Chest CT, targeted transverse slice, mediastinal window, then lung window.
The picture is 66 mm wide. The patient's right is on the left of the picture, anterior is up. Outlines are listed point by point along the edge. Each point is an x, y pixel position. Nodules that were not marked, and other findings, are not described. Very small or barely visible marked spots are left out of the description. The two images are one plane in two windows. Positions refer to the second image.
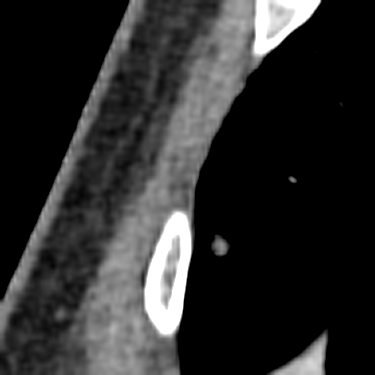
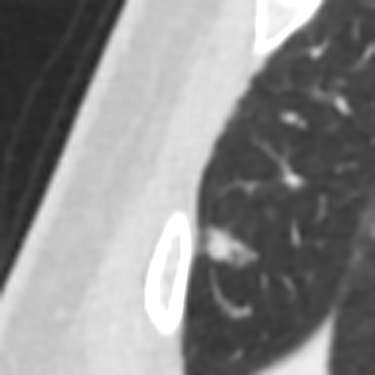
- Findings: There is a solid nodule in the lung, measuring about 6 mm.
- Position: 243,246 223,234 206,242 215,263 235,259.